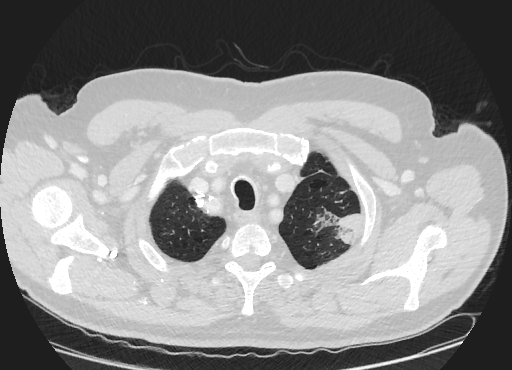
CT of the chest with intravenous contrast, five axial slices from top to bottom, lung window settings.
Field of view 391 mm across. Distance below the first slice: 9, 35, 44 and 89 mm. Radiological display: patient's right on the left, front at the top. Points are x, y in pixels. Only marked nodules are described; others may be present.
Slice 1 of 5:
A solid lung mass is seen in the left upper lobe; it measures about 27 by 21 mm on this slice. It is larger on the slices below. It lies at (349, 228).
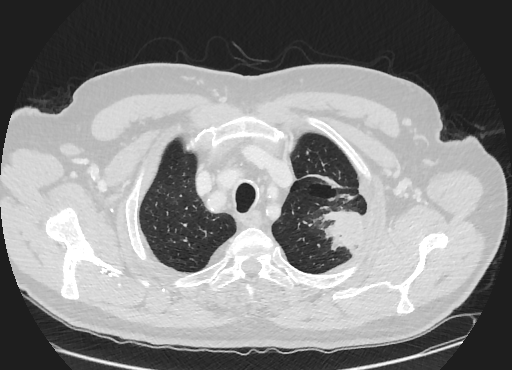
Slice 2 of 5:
The lung mass measures about 39 by 38 mm here. Location on the image: (346, 232).
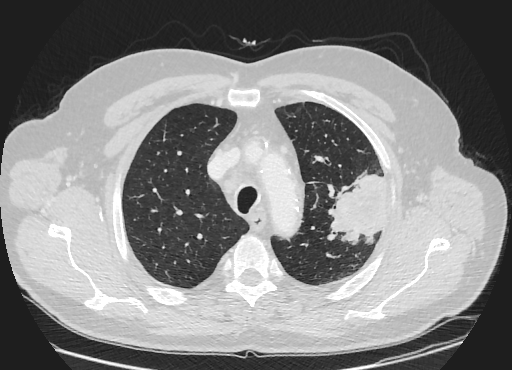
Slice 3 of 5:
The lung mass measures about 58 by 42 mm here. It is dense throughout, with no ground-glass part. It lies at (364, 212).
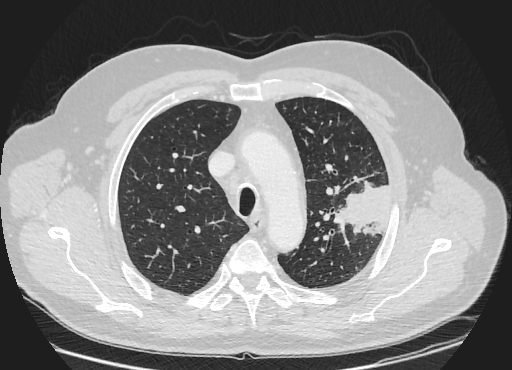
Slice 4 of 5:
At this level it is about 50 by 41 mm. Position: (369, 211).
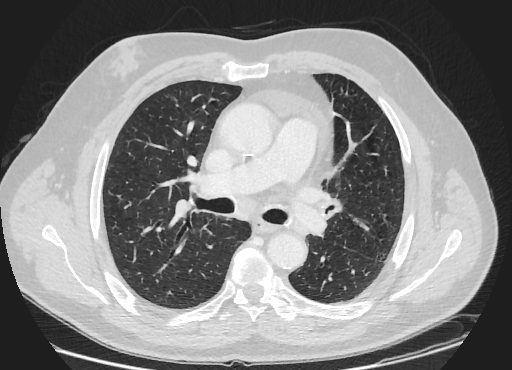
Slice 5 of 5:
No nodule is marked on this slice.
IMPRESSION: Solid lung mass in the left upper lobe, up to 58 mm on these images.